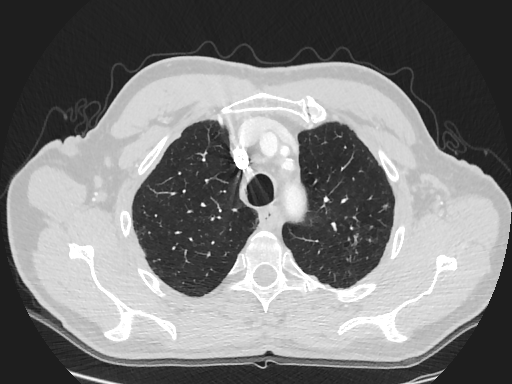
CT of the lungs with intravenous contrast, an overview slice, then enlarged views.
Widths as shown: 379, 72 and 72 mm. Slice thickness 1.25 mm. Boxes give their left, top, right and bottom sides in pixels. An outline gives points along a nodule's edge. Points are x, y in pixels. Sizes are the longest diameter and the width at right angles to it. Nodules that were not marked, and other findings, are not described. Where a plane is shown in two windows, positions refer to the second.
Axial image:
This slice shows a pulmonary nodule of about 4 mm in the left upper lobe, subpleural. It lies at (385, 207).
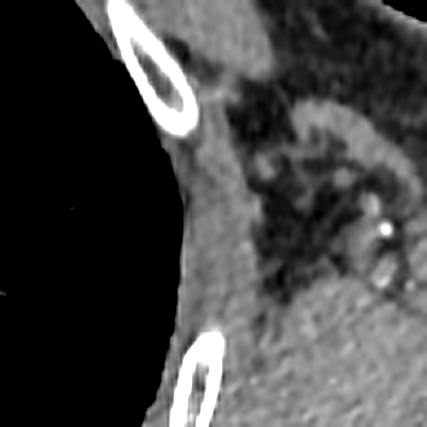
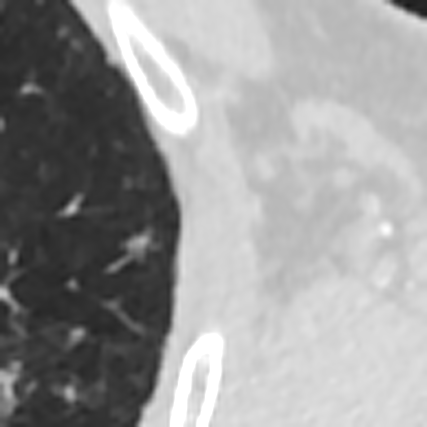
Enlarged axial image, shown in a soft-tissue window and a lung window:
A pulmonary nodule is seen in the left upper lobe, close to the pleura; it measures about 4 mm on this slice. It lies about 4 mm from the chest wall pleura. Its edge follows (148, 239) (129, 243) (129, 254) (139, 258) (148, 249).
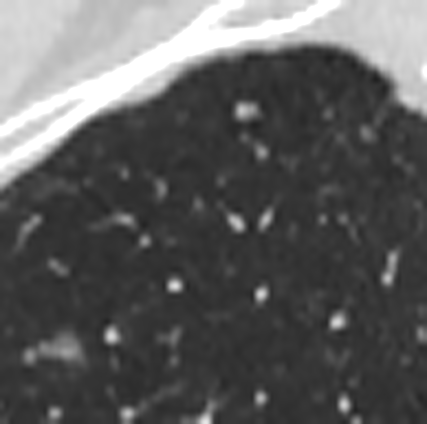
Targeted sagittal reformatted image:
This plane shows a pulmonary nodule of about 3 mm in the left upper lobe. It lies within left=241, top=104, right=255, bottom=118.
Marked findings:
Pulmonary nodule in the left upper lobe. It has a volume of about 19 mm³ and a craniocaudal extent of 2 mm.